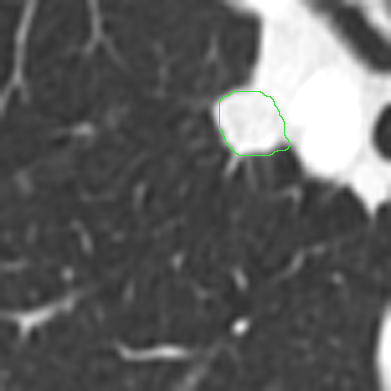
CT of the chest, magnified axial slice, lung window (level -550, width 1400 HU).
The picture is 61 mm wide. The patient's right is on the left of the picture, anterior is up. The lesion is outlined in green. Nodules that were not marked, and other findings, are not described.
Findings: A solid nodule is seen in the lung, abutting the mediastinal or hilar structures; it measures about 12 x 10 mm on this slice. It is dense throughout, with no ground-glass part.
Conclusion: 12 mm solid nodule in the lung.